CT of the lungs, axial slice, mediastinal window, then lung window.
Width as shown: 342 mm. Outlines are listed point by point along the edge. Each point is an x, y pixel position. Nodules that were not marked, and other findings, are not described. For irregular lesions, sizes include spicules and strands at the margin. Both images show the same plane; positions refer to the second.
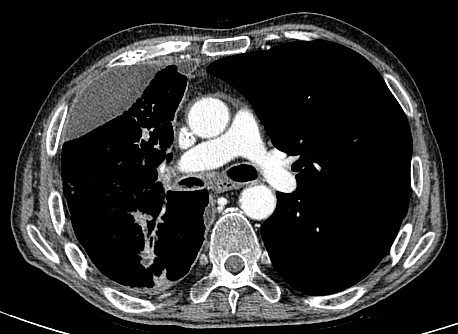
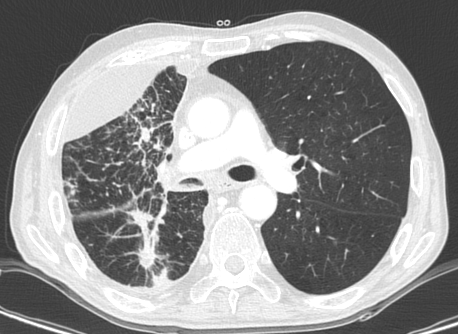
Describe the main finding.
There is a solid nodule in the right lung, posterior, measuring about 24 x 16 mm.
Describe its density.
It is of uniform soft-tissue density and hides the vessels within it. It is of soft-tissue attenuation, about 50 HU.
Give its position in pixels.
Outline: (155, 239) (151, 247) (148, 239) (145, 248) (139, 249) (140, 264) (144, 268) (154, 263) (153, 258) (158, 256) (153, 253) (156, 246).